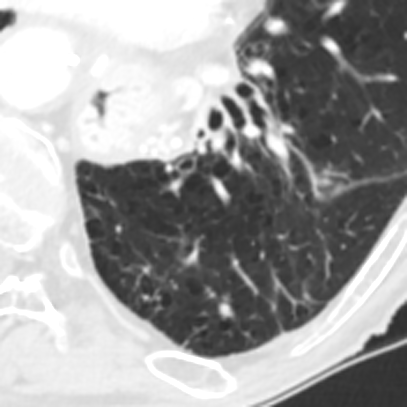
Chest CT, five magnified axial slices from top to bottom, lung window (level -550, width 1400 HU).
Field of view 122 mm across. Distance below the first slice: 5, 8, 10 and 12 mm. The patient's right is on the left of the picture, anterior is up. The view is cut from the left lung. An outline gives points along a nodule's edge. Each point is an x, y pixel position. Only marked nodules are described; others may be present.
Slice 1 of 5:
There is a solid pulmonary nodule in the left lung, measuring about 0.6 x 0.5 cm. Its edge follows 217,309 223,320 236,318 227,303.
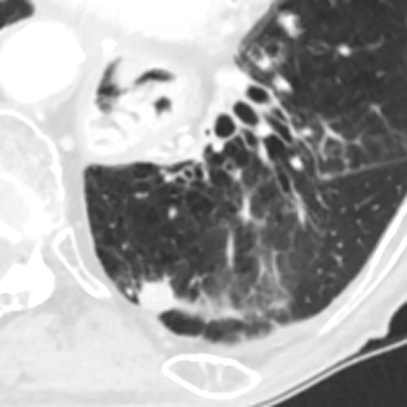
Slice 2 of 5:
Solid pulmonary nodule in the left lung, about 1.4 x 1.3 cm. Its edge follows 169,275 158,282 144,280 141,292 136,296 141,308 156,318 177,306.
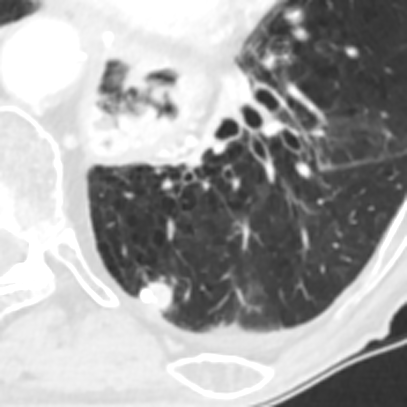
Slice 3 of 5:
This slice shows a solid pulmonary nodule of about 1.0 x 1.0 cm in the left lung. Its outline runs through 153,284 141,292 141,303 162,316 172,302 169,287.
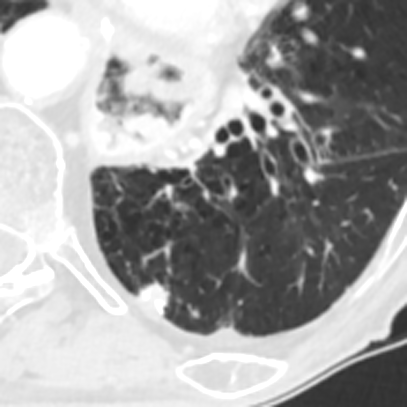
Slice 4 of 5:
Irregular nodule or cluster of touching nodules in the left lung, about 1.1 x 1.0 cm. Outline: 153,280 137,297 140,302 151,302 158,313 165,313 170,292.
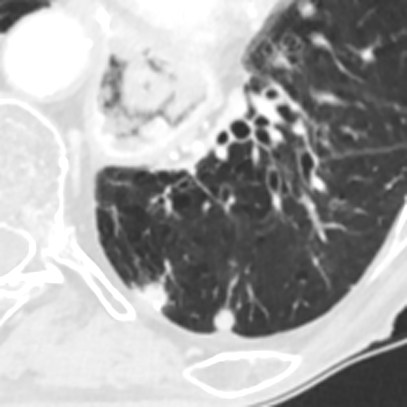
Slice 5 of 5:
This slice shows at least two nodules. (1) Irregular nodule or cluster of touching nodules, 1.2 x 1.1 cm, in the left lung, outline 166,275 142,290 132,285 137,300 149,302 160,311 170,301 170,293 163,291 168,280. (2) Solid pulmonary nodule, 0.8 x 0.6 cm, in the left lung, against the costal pleura, outline 221,310 215,318 217,328 232,332 235,318 230,310.
Conclusion: These slices show multiple nodules in the left lung.